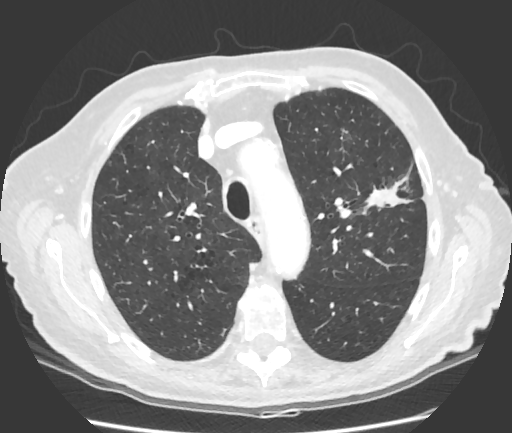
Chest CT with intravenous contrast, axial slice through the upper lungs, lung window settings.
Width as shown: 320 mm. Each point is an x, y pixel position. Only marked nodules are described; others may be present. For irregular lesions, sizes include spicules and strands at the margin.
- Findings: Solid nodule in the left upper lobe, about 2.6 x 1.6 cm.
- Position: (378, 197).
- Impression: Solid nodule in the left upper lobe, 2.6 cm.